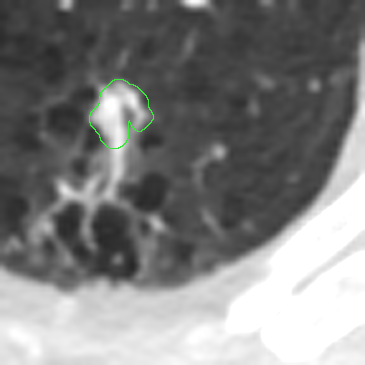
CT of the lungs, targeted axial slice, lung window settings.
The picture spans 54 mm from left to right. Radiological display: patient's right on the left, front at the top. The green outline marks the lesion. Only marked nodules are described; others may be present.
- Findings: This slice shows a solid nodule of about 1.0 x 0.9 cm in the lung, away from the chest wall.